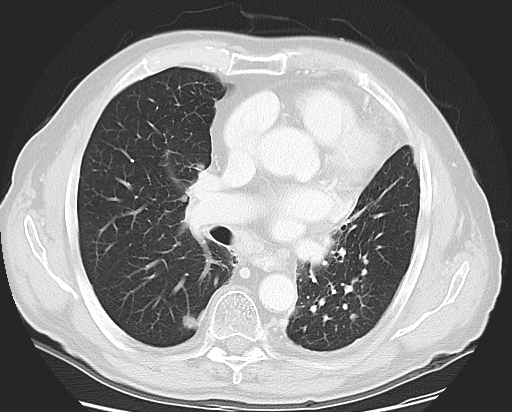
CT of the lungs with intravenous contrast, series of six axial images, cranial to caudal, lung window (level -500, width 1500 HU).
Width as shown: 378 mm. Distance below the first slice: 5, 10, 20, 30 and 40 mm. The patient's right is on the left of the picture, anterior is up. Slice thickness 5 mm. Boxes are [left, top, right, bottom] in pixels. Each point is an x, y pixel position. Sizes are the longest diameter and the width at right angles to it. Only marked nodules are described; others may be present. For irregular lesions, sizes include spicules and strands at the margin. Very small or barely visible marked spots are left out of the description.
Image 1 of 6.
Two nodules are seen on this slice. (1) Nodule, 0.3 x 0.2 cm, in the mid zone of the right lung, surrounded by aerated lung, at (161, 217). (2) Nodule, 1.1 x 0.8 cm, in the right mid lung, against the mediastinum or hilum, within [194, 163, 205, 177].
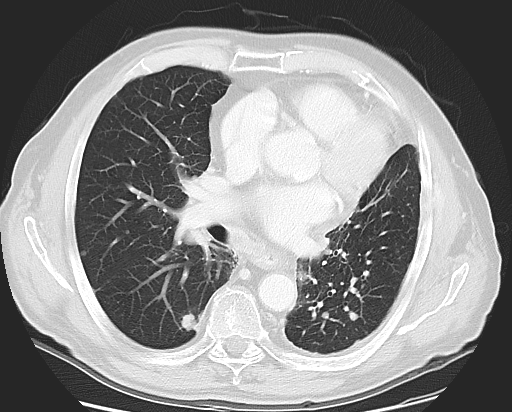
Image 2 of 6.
A nodule is seen in the right mid lung, posterior, against the mediastinum or hilum; it measures about 1.4 x 1.1 cm on this slice. Position: [183, 316, 198, 330].
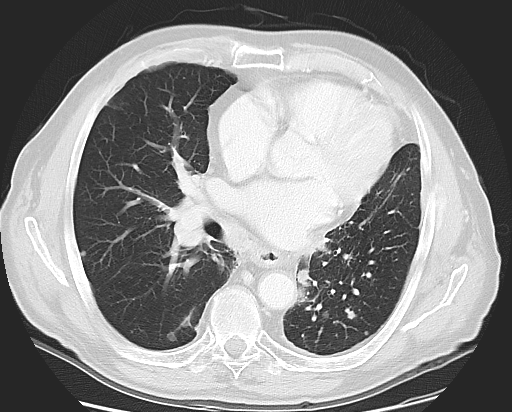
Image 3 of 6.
There are four pulmonary nodules on this slice. (1) Nodule, 0.4 x 0.4 cm, in the right mid lung, at (83, 253). (2) 1.3 x 1.2 cm nodule in the right mid zone, posteriorly, against the mediastinum or hilum, within [181, 313, 196, 330]. (3) 0.6 x 0.6 cm nodule in the left lung, posteriorly, surrounded by aerated lung, within [322, 311, 329, 318]. (4) 1.0 x 0.8 cm nodule in the left lung, posteriorly, within [349, 310, 359, 322].
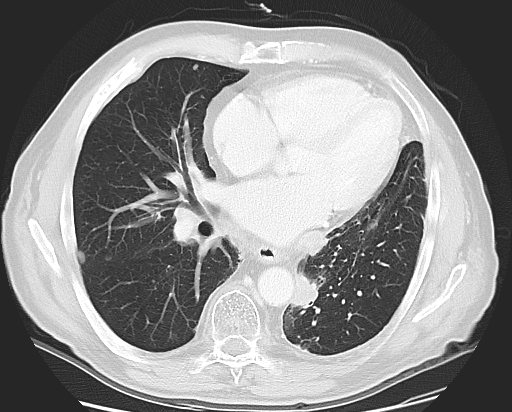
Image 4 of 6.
This slice shows three pulmonary nodules. (1) Nodule, 1.1 x 0.5 cm, in the right mid zone, in contact with the chest wall pleura, within [79, 250, 86, 264]. (2) 0.9 x 0.7 cm nodule in the right mid zone, posterior, close to the pleura, within [168, 331, 178, 340]. (3) 2.5 x 1.3 cm solid nodule in the left lung, within [293, 274, 312, 305].
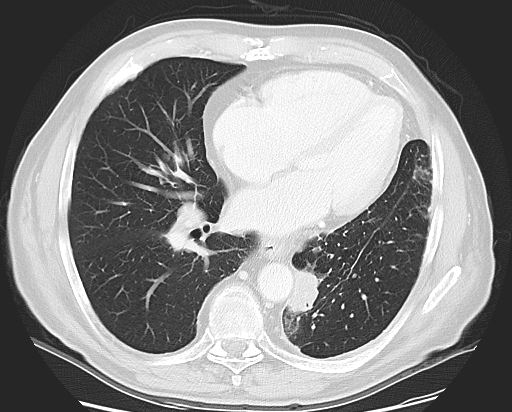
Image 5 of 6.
There are three pulmonary lesions on this slice. (1) 0.5 x 0.5 cm nodule in the right lung, anteriorly, surrounded by aerated lung, at (165, 110). (2) 3.0 x 2.6 cm solid mass in the left lung, within [288, 269, 320, 308]. (3) 1.1 x 0.8 cm nodule in the left lung, within [312, 243, 323, 255].
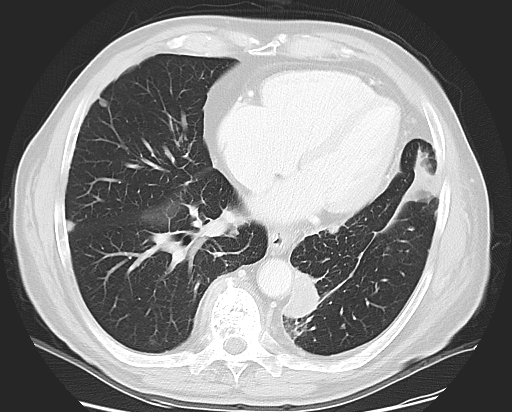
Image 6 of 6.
This slice shows at least two lesions. (1) 3.8 x 2.9 cm group of merging nodules or irregular mass in the left lung, within [284, 266, 319, 317]. (2) Nodule, 2.0 x 1.2 cm, in the left lung, anteriorly, within [413, 158, 429, 184].
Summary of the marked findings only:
Multiple pulmonary lesions in both lungs.